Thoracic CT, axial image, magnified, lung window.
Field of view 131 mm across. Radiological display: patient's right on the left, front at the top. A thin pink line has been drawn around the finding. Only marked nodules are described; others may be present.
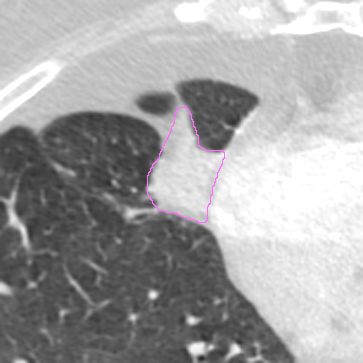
On this image: Solid mass in the lung, about 4.1 x 2.9 cm. It is of uniform soft-tissue density and hides the vessels within it.